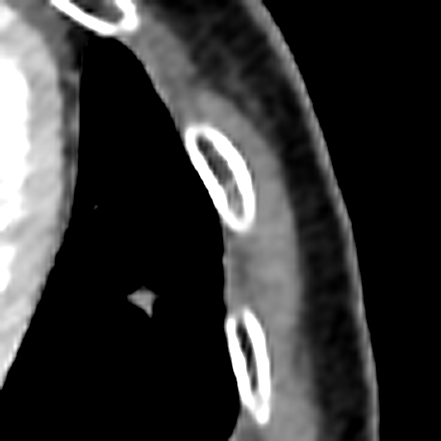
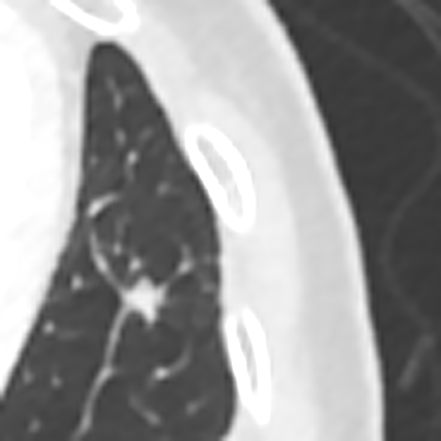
CT of the chest, one nodule in several planes.
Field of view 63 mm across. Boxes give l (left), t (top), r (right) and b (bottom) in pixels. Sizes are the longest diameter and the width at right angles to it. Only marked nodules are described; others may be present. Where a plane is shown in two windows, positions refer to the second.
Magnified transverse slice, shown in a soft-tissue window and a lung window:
This slice shows a solid nodule of about 0.6 x 0.6 cm in the lung, peripheral. Distance to the pleura is about 8 mm. Position: l=125, t=278, r=167, b=325.
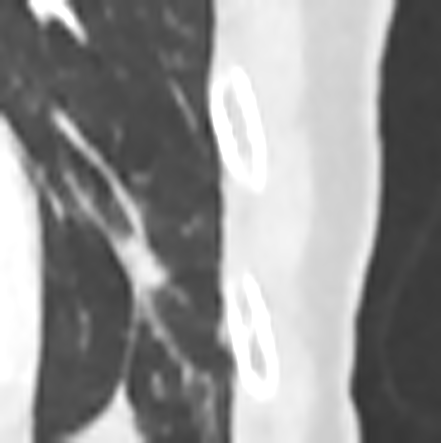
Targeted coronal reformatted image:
A solid nodule is seen in the lung; it measures about 0.9 x 0.6 cm on this plane. It lies within l=119, t=243, r=168, b=294.
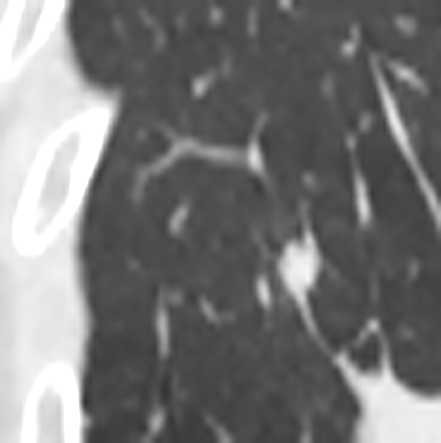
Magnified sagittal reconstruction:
This plane shows a solid nodule of about 0.8 x 0.6 cm in the lung. Location on the image: l=281, t=243, r=321, b=294.
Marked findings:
Solid nodule in the lung, up to 0.9 cm on these images.